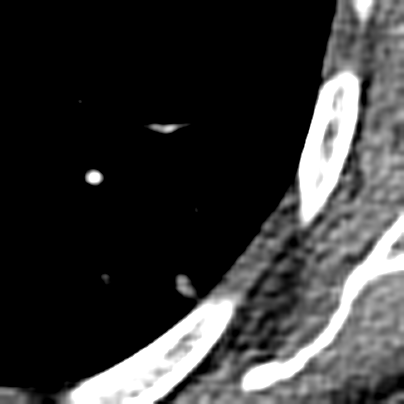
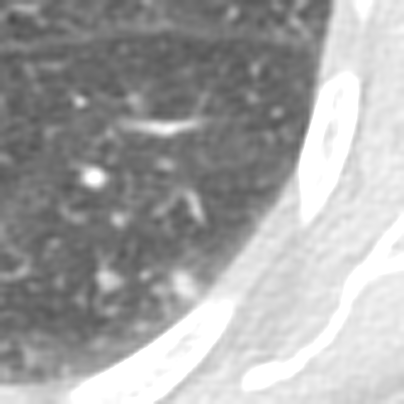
Chest CT, magnified axial image, shown in a soft-tissue window and a lung window.
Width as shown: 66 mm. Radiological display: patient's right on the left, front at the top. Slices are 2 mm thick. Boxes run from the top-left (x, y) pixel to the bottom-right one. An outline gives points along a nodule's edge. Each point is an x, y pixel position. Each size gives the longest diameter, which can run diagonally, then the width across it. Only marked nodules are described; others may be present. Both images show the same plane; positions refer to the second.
This slice shows two pulmonary nodules. (1) Nodule, 5 by 3 mm, peripheral, within (97, 273) to (125, 291). (2) 5 mm nodule, outline 182,273 175,281 176,294 197,300 202,295 198,279.